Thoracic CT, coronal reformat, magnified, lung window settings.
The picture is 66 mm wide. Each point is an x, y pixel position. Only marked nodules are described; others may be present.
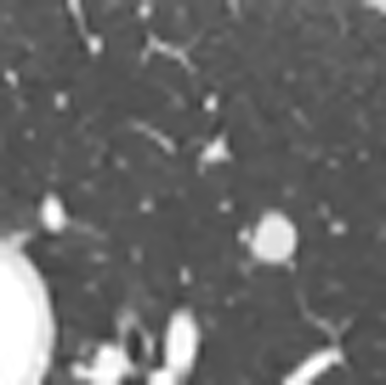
- Findings: This plane shows a solid nodule of about 1.0 x 0.8 cm in the lung.
- Appearance: It is dense throughout, with no ground-glass part.
- Position: (277, 240).
- Impression: 1.0 cm solid nodule in the lung.